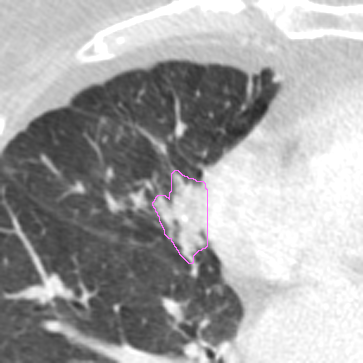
CT of the chest, axial slice, magnified, lung window settings.
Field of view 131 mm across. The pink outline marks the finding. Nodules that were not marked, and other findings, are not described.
On this image: A solid mass is seen in the lung; it measures about 3.3 x 1.9 cm on this slice.